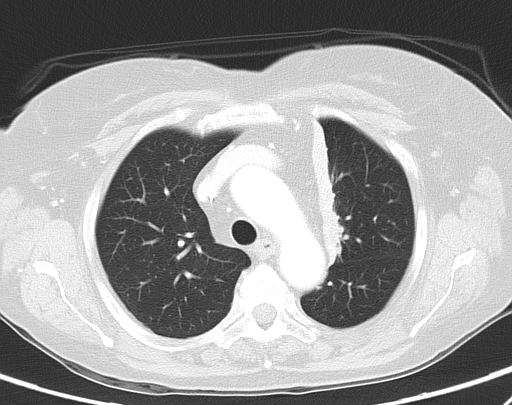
Thoracic CT with intravenous contrast, axial image through the upper lungs, lung window.
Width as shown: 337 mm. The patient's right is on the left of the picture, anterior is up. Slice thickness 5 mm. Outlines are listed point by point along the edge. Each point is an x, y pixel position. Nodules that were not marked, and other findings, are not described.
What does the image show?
There is a band-like opacity in the left upper zone, against the mediastinum or hilum, measuring about 96 by 14 mm.
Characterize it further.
It is of uniform soft-tissue density and hides the vessels within it.
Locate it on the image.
Outline: 313,122 313,169 319,197 320,222 330,266 341,250 341,226 333,207 333,193 328,173 327,152 322,129 317,123.